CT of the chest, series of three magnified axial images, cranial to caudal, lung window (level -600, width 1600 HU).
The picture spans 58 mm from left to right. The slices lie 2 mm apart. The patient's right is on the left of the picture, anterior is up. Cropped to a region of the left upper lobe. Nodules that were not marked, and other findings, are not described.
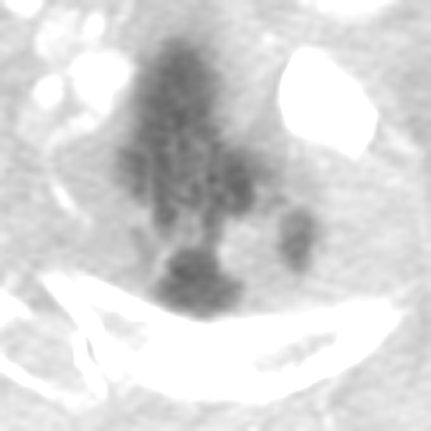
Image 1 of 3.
A lung nodule is seen in the left upper lobe, abutting the pleura; it measures about 1.2 x 1.1 cm on this slice.
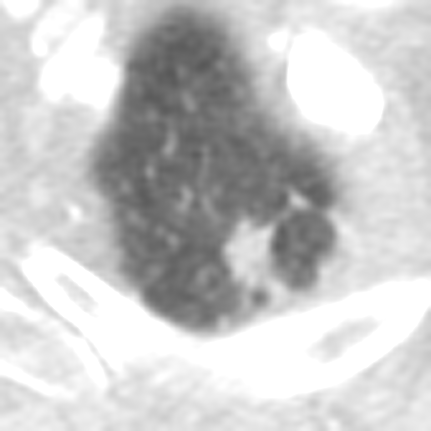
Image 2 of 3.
There is a lung nodule in the left upper lobe, against the costal pleura, measuring about 1.3 x 1.0 cm.
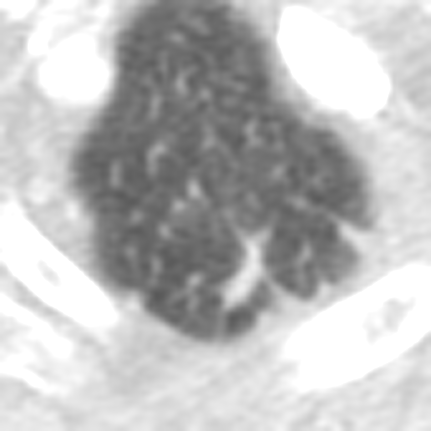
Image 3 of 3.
Lung nodule in the left upper lobe, about 1.4 x 0.6 cm.
Conclusion: Lung nodule in the left upper lobe, up to 1.4 cm on these images.